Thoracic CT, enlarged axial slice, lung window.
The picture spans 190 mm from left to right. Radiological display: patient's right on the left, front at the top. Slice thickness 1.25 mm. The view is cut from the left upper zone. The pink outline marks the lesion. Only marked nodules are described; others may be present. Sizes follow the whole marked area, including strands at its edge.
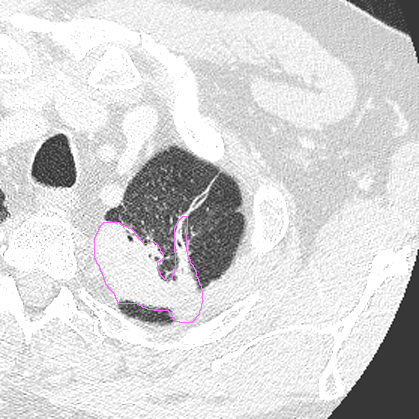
Description: Solid mass in the left upper zone, about 5.9 x 4.8 cm.